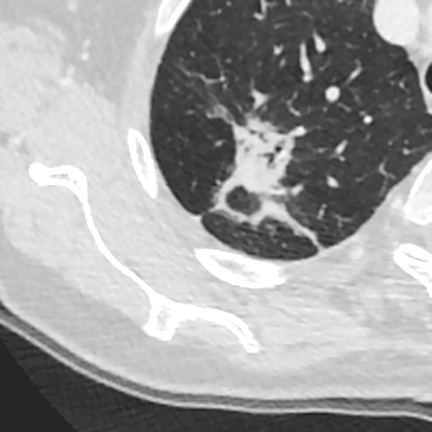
Thoracic CT, enlarged axial slice, lung window (level -500, width 1500 HU).
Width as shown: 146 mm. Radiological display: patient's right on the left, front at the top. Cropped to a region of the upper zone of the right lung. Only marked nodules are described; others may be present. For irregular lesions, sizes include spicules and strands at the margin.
A lobulated or irregular solid mass is seen in the right upper zone; it measures about 55 x 39 mm on this slice.